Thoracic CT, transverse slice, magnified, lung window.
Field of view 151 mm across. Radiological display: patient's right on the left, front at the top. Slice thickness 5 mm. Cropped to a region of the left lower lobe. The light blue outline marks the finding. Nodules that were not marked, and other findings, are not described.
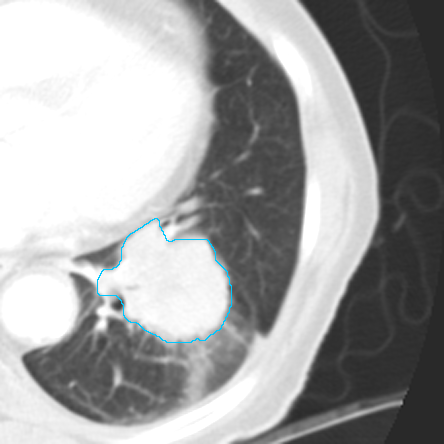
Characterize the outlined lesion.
This slice shows a solid mass of about 4.5 x 4.0 cm in the left lower lobe.
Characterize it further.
It is of uniform soft-tissue density and hides the vessels within it.